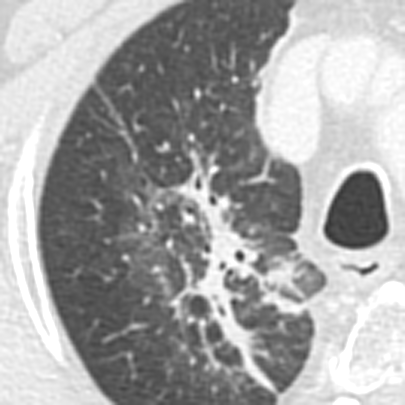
CT of the chest, series of seven enlarged axial images, cranial to caudal, lung window.
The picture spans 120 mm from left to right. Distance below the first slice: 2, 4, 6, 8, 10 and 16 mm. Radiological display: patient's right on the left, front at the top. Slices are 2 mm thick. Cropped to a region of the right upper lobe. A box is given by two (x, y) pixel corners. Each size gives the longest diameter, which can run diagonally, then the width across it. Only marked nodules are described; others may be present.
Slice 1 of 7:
This slice shows a solid nodule of about 8 mm in the right upper lobe. It is larger on the slices below. Position: (271, 262)-(294, 288).
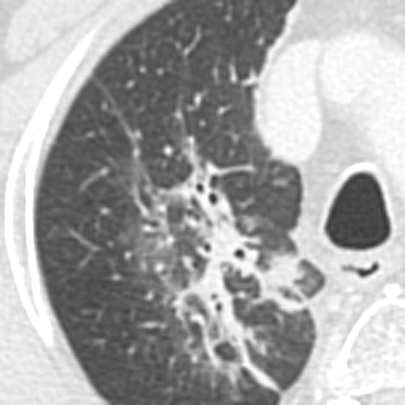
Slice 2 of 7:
This slice shows a solid nodule of about 10 by 9 mm in the right upper lobe. It is larger on the slices below. Position: (268, 259)-(300, 288).
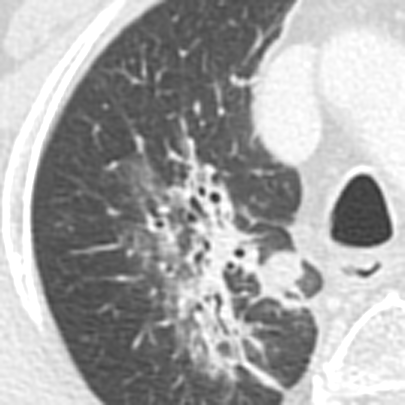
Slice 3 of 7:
This slice shows a solid nodule of about 12 by 10 mm in the right upper lobe. It is larger on the slices below. Position: (268, 256)-(300, 291).
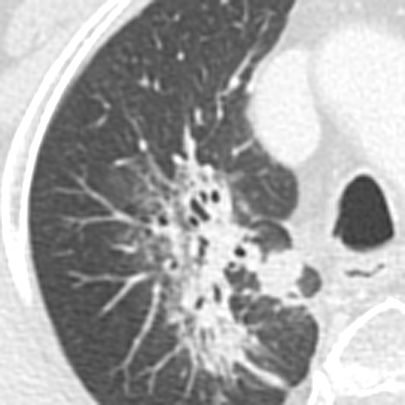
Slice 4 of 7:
Solid nodule in the right upper lobe, about 16 by 11 mm. Position: (262, 253)-(303, 300).
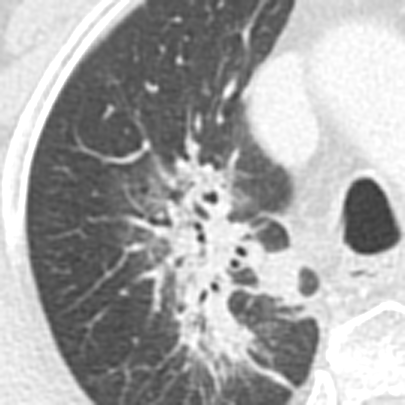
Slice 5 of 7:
There is a solid nodule in the right upper lobe, measuring about 17 by 11 mm. Position: (262, 250)-(300, 306).
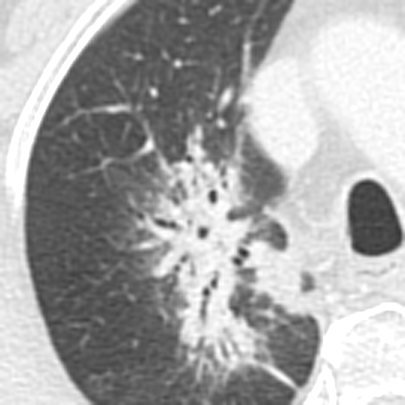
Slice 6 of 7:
This slice shows a solid nodule of about 23 by 17 mm in the right upper lobe, abutting the mediastinal or hilar structures. It is dense throughout, with no ground-glass part. It lies within (253, 244)-(306, 314).
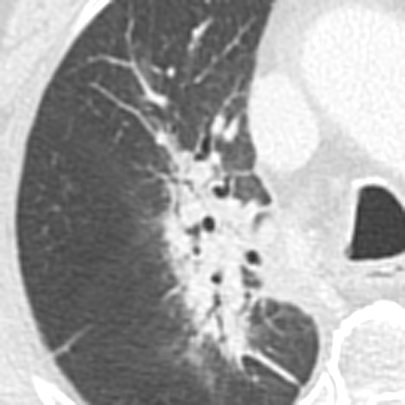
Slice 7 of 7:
Solid nodule in the right upper lobe, about 24 by 12 mm. Position: (260, 236)-(312, 311).
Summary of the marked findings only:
Solid nodule in the right upper lobe, up to 24 mm on these images.